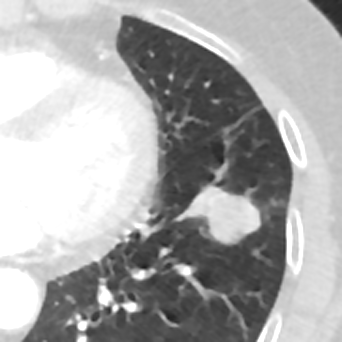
Thoracic CT, targeted axial image, lung window (level -500, width 1500 HU).
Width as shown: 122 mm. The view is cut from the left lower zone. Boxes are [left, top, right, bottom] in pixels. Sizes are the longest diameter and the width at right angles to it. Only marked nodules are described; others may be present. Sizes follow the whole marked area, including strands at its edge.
- Findings: This slice shows an irregular solid pulmonary nodule of about 2.9 x 1.9 cm in the lower zone of the left lung.
- Appearance: It is dense throughout, with no ground-glass part.
- Position: Its bounding box is [179, 187, 258, 241].
- Impression: Solid pulmonary nodule in the left lower lung, 2.9 cm.